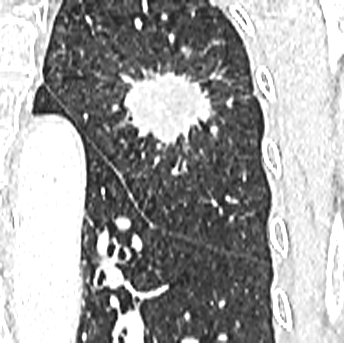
CT of the lungs, targeted coronal reconstruction, lung window (level -550, width 1400 HU).
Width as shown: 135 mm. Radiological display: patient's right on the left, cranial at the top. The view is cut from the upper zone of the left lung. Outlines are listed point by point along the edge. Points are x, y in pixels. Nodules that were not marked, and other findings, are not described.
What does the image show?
Solid mass in the left upper zone, about 3.4 x 2.8 cm.
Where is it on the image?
Its outline runs through 197,83 173,76 133,83 125,104 130,108 130,118 139,127 140,134 157,136 160,144 169,145 179,136 188,135 196,123 207,119 211,102.